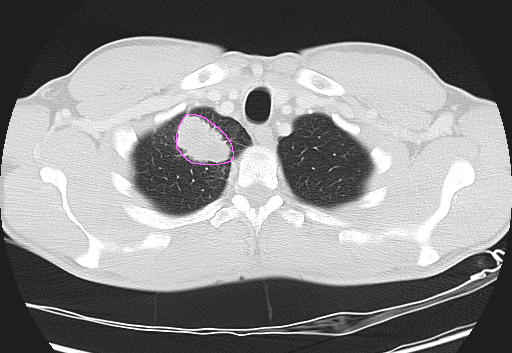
Chest CT, contrast-enhanced, axial image, lung window.
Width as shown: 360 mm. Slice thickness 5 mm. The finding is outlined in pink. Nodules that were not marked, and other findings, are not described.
There is a solid lung mass in the right upper lobe, measuring about 44 by 30 mm.